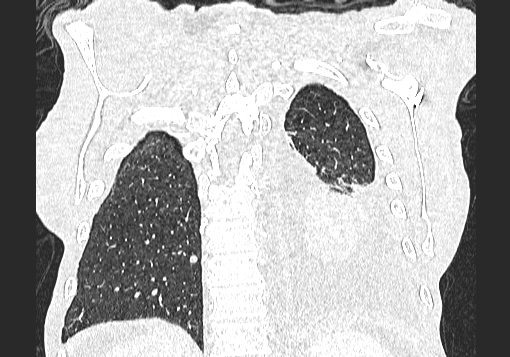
Chest CT with intravenous contrast, coronal reformatted image, lung window (level -550, width 1400 HU).
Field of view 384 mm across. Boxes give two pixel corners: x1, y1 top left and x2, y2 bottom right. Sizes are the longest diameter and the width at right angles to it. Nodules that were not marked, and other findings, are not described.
This plane shows a solid nodule of about 0.7 x 0.6 cm in the right lower zone. Its bounding box is x1=190 y1=256 x2=197 y2=263.